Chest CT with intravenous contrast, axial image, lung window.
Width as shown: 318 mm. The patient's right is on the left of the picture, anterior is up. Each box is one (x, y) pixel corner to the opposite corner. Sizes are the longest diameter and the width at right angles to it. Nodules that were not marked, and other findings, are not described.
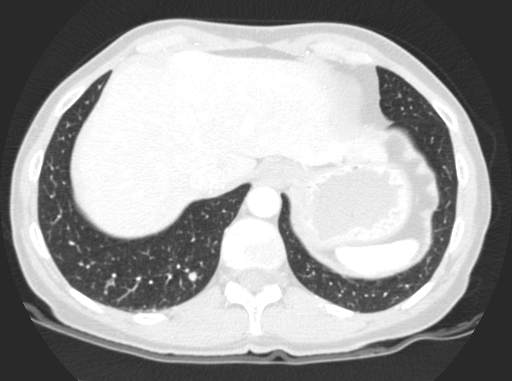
Nodule in the basal zone of the right lung, posterior, about 6 mm. It lies within (189, 272) to (196, 281).